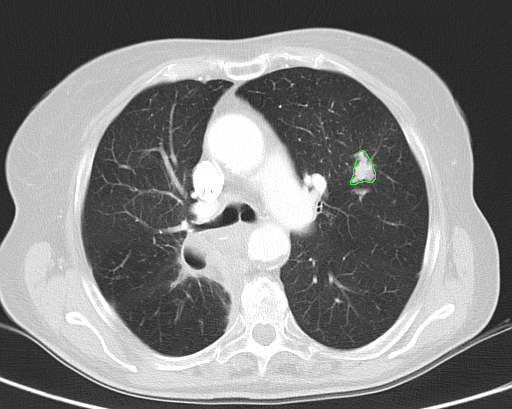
Thoracic CT, transverse slice, lung window.
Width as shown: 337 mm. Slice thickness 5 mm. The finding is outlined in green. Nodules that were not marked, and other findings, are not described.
Description: This slice shows a solid nodule of about 23 by 16 mm in the left lung, surrounded by aerated lung.
Summary: Solid nodule in the left lung, 23 mm.